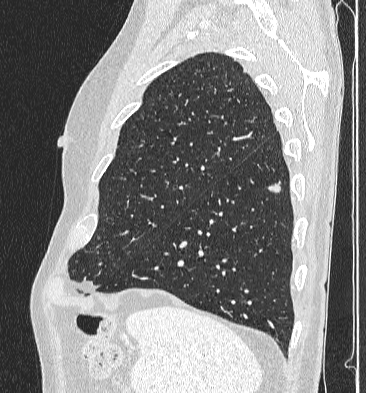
CT of the lungs with intravenous contrast, sagittal reconstruction, lung window (level -500, width 1500 HU).
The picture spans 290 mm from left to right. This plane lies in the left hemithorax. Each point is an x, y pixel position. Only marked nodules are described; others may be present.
FINDINGS: Solid pulmonary nodule in the left mid zone, posterior, about 9 mm. It is of uniform soft-tissue density and hides the vessels within it. Location on the image: (274, 188).